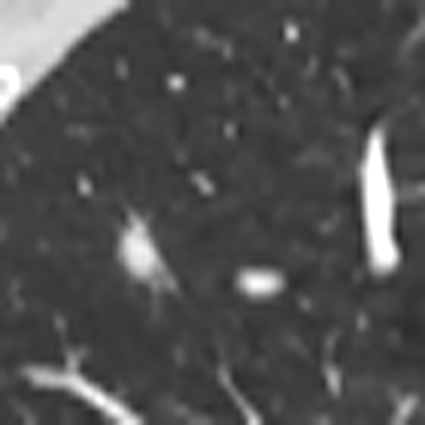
CT of the lungs, enlarged coronal reformat, lung window (level -500, width 1500 HU).
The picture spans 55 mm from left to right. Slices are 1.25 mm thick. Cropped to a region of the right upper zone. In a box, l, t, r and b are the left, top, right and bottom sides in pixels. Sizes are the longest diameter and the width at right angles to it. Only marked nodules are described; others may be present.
Findings: A solid nodule is seen in the right upper zone; it measures about 6 x 4 mm on this plane. It is of uniform soft-tissue density and hides the vessels within it. It lies within l=123, t=232, r=159, b=269.